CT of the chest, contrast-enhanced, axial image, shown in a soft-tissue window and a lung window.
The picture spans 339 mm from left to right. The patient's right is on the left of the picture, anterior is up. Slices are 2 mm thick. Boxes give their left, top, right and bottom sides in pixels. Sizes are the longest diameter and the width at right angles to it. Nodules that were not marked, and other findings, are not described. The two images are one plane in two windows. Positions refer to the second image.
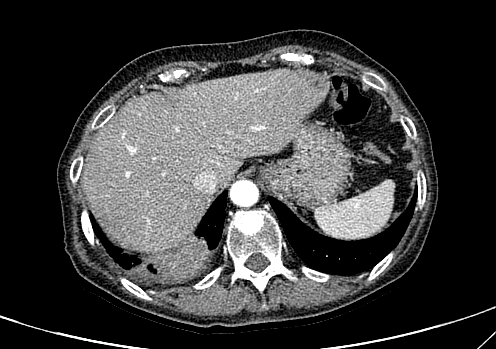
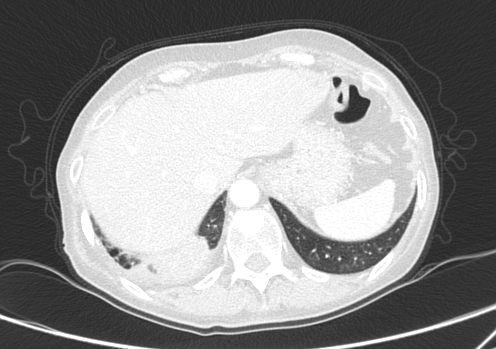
This slice shows a solid lesion of about 62 x 31 mm in the right lower lobe, posteriorly. It is of soft-tissue attenuation, about 60 HU. Location on the image: left=128, top=233, right=215, bottom=285.